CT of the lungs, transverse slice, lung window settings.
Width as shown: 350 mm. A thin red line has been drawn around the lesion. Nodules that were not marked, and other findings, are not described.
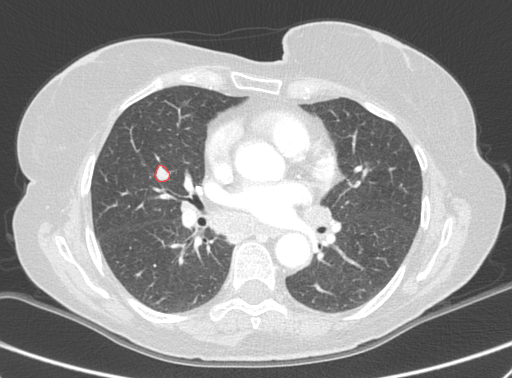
A nodule is seen in the right mid zone, away from the chest wall; it measures about 1.0 x 0.9 cm on this slice.